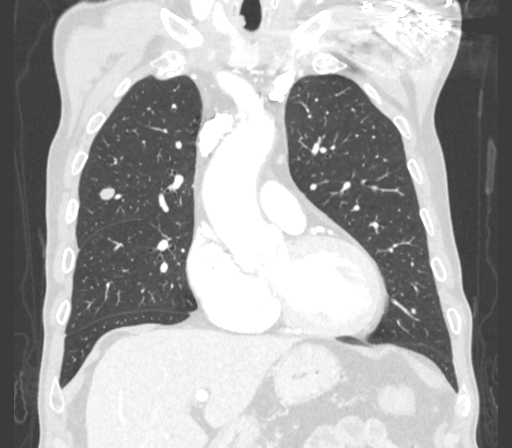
Chest CT with intravenous contrast, coronal reformat, lung window settings.
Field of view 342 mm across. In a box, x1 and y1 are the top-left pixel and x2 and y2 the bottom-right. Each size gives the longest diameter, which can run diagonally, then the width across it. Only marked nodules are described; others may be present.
Findings: A solid nodule is seen in the right mid zone; it measures about 11 x 9 mm on this plane. It is dense throughout, with no ground-glass part. Location on the image: x1=100 y1=187 x2=114 y2=200.
Conclusion: 11 mm solid nodule in the right mid lung.